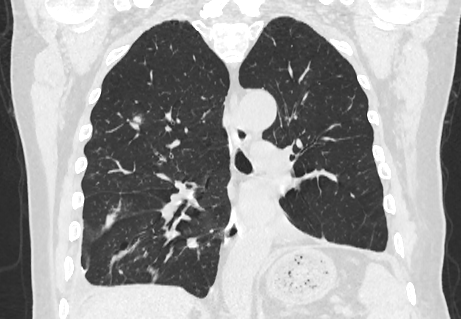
Chest CT without contrast, coronal reconstruction, lung window.
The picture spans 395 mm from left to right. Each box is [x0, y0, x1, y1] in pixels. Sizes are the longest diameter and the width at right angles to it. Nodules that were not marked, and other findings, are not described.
On this image: This plane shows a solid nodule of about 7 mm in the right upper lobe. It is of uniform soft-tissue density and hides the vessels within it. It lies within [134, 117, 141, 123].
Summary: Solid nodule in the right upper lobe, mean diameter 6 mm.